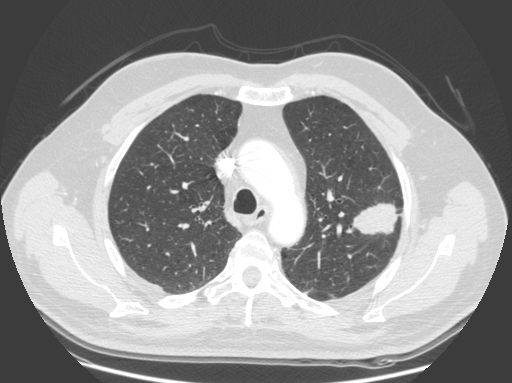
CT of the lungs, series of six axial images, cranial to caudal, lung window.
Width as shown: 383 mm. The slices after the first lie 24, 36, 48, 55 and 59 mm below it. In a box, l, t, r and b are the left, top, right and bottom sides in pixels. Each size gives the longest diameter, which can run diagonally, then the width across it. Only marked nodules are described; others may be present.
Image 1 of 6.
A solid mass is seen in the left upper lobe; it measures about 33 x 22 mm on this slice. It is dense throughout, with no ground-glass part. Location on the image: l=354, t=204, r=397, b=233.
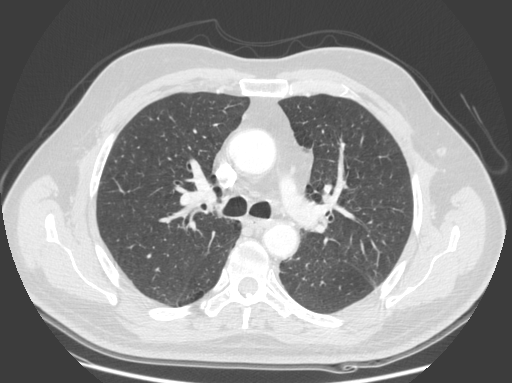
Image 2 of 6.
No nodule is recorded at this level.
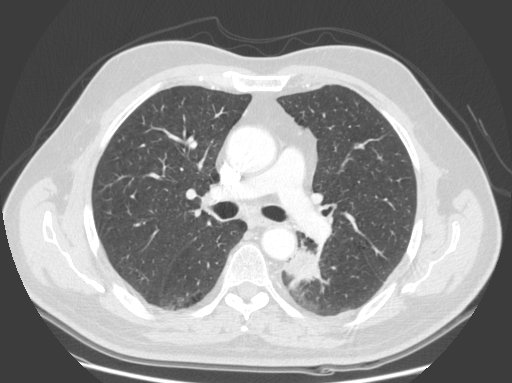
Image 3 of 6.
There is a solid mass in the mid zone of the left lung, posteriorly, abutting the mediastinal or hilar structures, measuring about 29 x 22 mm. Its bounding box is l=283, t=250, r=320, b=281.
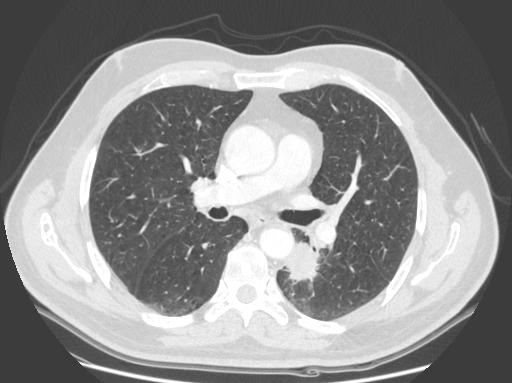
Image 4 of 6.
This slice shows a solid mass of about 28 x 24 mm in the left mid zone, posteriorly, against the mediastinum or hilum. Position: l=287, t=244, r=316, b=279.
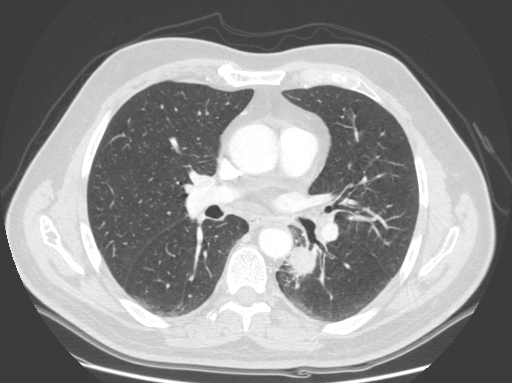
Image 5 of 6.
This slice shows a solid mass of about 21 x 18 mm in the left mid zone, posterior. Its bounding box is l=290, t=247, r=314, b=273.
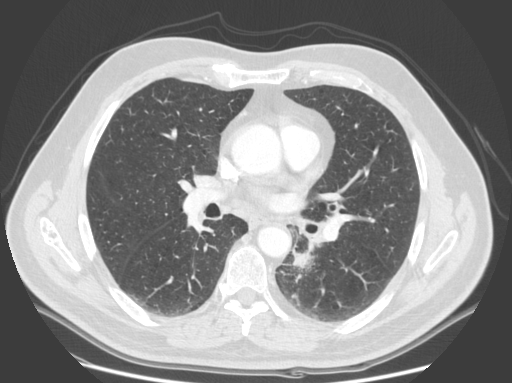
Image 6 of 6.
There is a solid mass in the left mid zone, posterior, measuring about 14 x 10 mm. This slice passes near its lower edge. Position: l=293, t=254, r=310, b=267.
Summary: Two lesions are seen on these slices in the left lung.